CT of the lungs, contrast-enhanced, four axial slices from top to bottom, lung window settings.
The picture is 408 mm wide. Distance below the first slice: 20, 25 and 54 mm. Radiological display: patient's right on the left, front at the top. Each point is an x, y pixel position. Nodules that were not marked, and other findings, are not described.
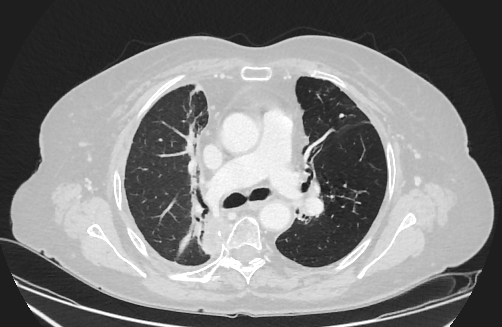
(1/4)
No nodule is recorded at this level.
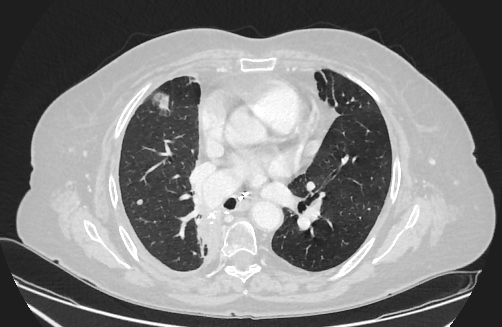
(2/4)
Solid nodule in the right mid lung, anterior, about 12 x 8 mm. Location on the image: (164, 102).
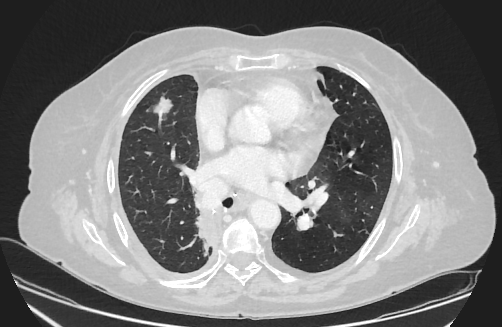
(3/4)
At this level it is about 17 x 13 mm. Location on the image: (165, 105).
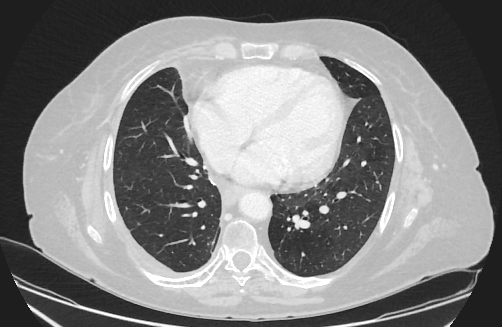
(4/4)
No nodule is recorded at this level.
Impression: Solid nodule in the right mid zone, up to 17 mm on these images.